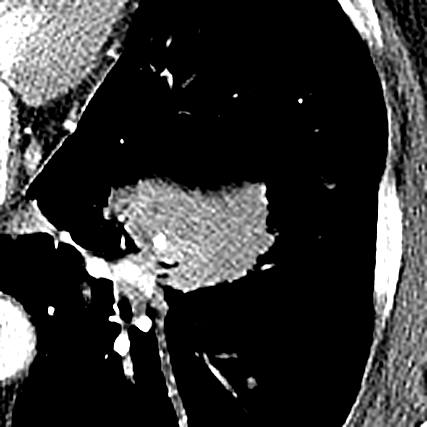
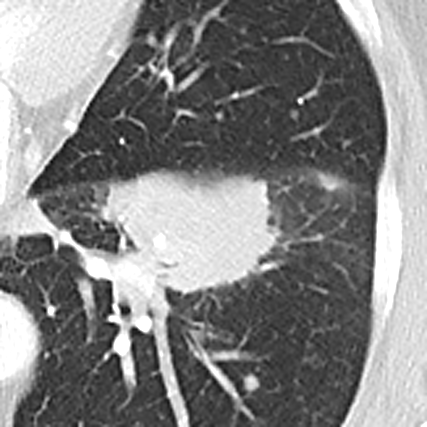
Chest CT, enlarged transverse slice, shown in a soft-tissue window and a lung window.
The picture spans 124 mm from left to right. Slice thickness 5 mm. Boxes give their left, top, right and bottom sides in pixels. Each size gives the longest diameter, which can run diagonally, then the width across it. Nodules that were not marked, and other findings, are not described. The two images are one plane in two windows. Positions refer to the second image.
Findings: There are three pulmonary lesions on this slice. (1) Solid mass, 5.4 x 4.5 cm, within left=107, top=173, right=274, bottom=311. (2) Nodule, 0.5 x 0.4 cm, surrounded by aerated lung, within left=246, top=377, right=261, bottom=392. (3) Nodule, 0.7 x 0.6 cm, within left=322, top=173, right=345, bottom=193.
Summary: Three pulmonary lesions, the largest 5.4 cm on this slice.